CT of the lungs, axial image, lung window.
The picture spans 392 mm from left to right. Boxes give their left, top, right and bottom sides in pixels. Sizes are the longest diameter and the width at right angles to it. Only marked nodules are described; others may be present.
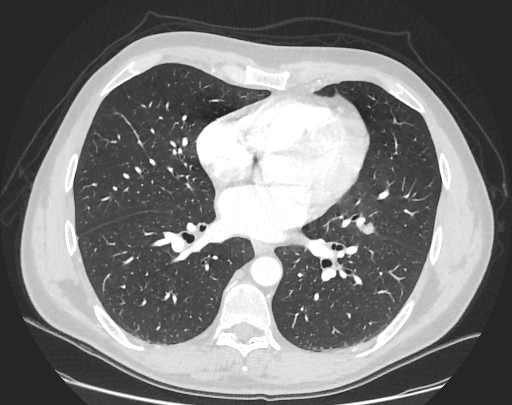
On this image: Solid lung nodule in the left lung, about 12 x 9 mm. Location on the image: left=359, top=223, right=374, bottom=234.